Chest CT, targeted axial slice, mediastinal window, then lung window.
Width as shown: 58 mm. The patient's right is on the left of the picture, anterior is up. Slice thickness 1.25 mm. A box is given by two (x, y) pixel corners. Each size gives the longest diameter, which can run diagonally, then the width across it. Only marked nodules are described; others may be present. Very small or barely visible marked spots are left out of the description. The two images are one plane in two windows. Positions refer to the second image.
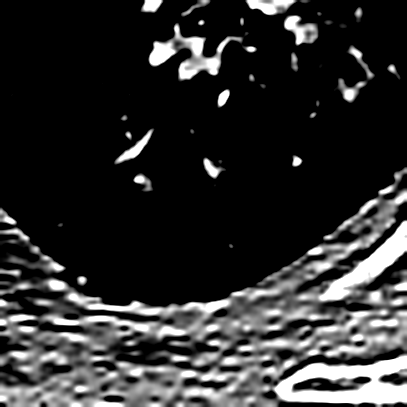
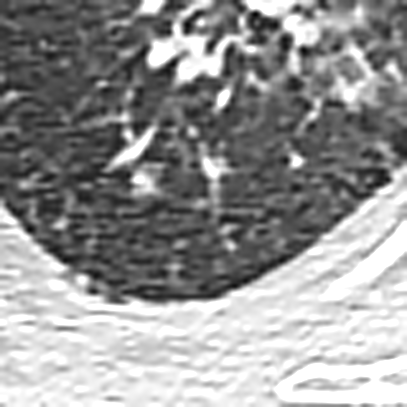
FINDINGS: At least two nodules are seen on this slice. (1) Nodule, 6 mm, within (132, 168)-(172, 202). (2) Nodule, 4 mm, within (204, 160)-(231, 180).
IMPRESSION: Multiple pulmonary nodules, up to 6 mm here.